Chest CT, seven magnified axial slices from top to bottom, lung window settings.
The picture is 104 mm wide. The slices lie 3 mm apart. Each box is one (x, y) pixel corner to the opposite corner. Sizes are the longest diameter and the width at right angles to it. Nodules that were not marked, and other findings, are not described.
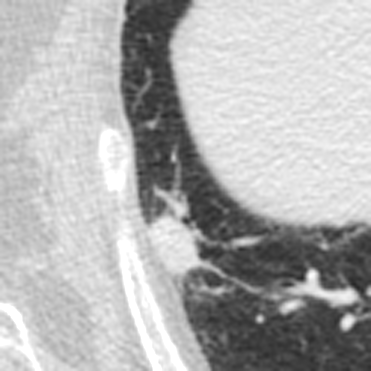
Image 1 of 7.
There is a solid nodule in the lung, against the costal pleura, measuring about 1.7 x 1.1 cm. Location on the image: (152, 217) to (198, 273).
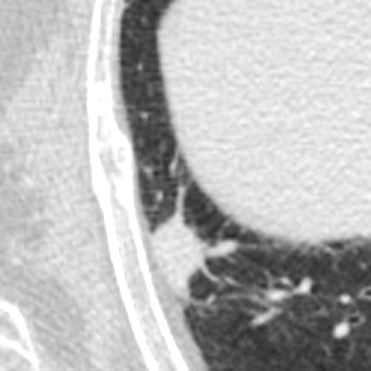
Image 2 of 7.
A solid nodule is seen in the lung, against the costal pleura; it measures about 2.1 x 1.4 cm on this slice. It is of uniform soft-tissue density and hides the vessels within it. Position: (154, 220) to (204, 292).
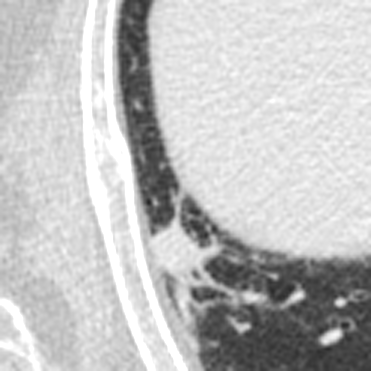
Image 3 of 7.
A solid nodule is seen in the lung; it measures about 1.5 x 1.4 cm on this slice. Position: (151, 226) to (201, 276).
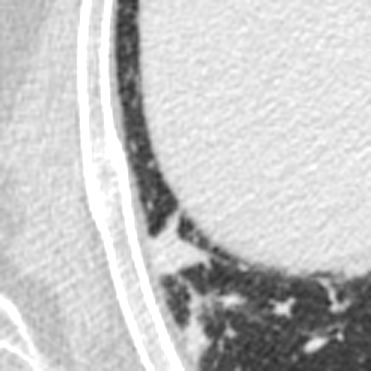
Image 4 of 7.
There is a solid nodule in the lung, measuring about 1.3 x 1.3 cm. Its bounding box is (148, 232) to (192, 276).
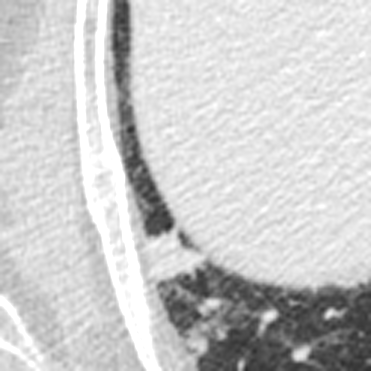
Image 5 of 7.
This slice shows two pulmonary nodules. (1) 1.7 x 1.5 cm solid nodule, in contact with the chest wall pleura, within (145, 232) to (201, 280). (2) Nodule, 0.8 x 0.7 cm, abutting the pleura, within (184, 326) to (207, 355).
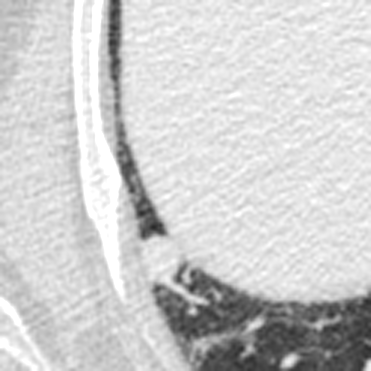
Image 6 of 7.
There is a solid nodule in the lung, measuring about 1.4 x 1.2 cm. It lies within (142, 238) to (180, 283).
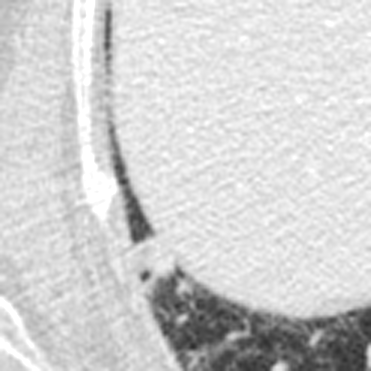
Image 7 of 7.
A solid nodule is seen in the lung; it measures about 1.3 x 0.8 cm on this slice. It is larger on the slices above. Position: (142, 235) to (177, 280).
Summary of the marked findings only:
Two nodules are seen on these slices.